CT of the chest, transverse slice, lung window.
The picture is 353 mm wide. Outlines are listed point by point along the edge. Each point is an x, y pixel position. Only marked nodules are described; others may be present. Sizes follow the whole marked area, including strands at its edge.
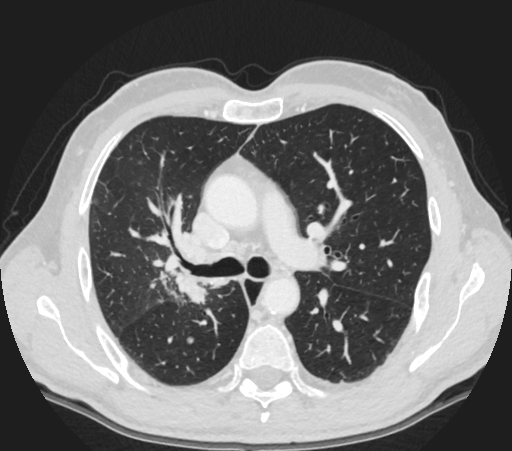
At least two lesions are seen on this slice. (1) 0.5 x 0.4 cm nodule in the right lung, posterior, away from the chest wall, at (190, 340). (2) Group of merging nodules or irregular mass, 3.6 x 1.8 cm, in the right upper lobe, outline 176,278 181,290 188,292 193,301 204,304 207,291 204,287 198,285 200,283 208,283 210,287 218,287 227,283 206,281 186,276 178,276.